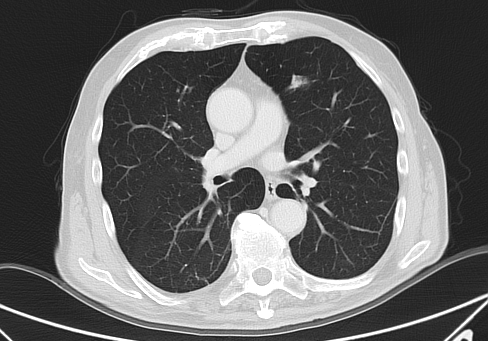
Thoracic CT, contrast-enhanced, transverse slice, lung window settings.
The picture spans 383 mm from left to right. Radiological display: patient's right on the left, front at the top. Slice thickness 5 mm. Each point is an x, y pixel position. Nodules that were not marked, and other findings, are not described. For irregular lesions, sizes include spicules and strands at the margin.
On this image: This slice shows a cluster of touching nodules or irregular nodule of about 1.7 x 1.0 cm in the mid zone of the left lung, anterior. Position: (299, 79).